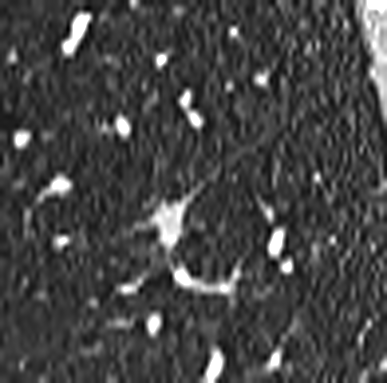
Thoracic CT, magnified sagittal reformatted image, lung window.
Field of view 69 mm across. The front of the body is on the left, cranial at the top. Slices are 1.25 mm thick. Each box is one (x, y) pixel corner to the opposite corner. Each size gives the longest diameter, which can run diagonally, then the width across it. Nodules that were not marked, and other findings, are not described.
Description: Solid nodule in the lung, about 8 by 6 mm. It is dense throughout, with no ground-glass part. Location on the image: (155, 202) to (188, 243).
Conclusion: Solid nodule in the lung, mean diameter 7 mm.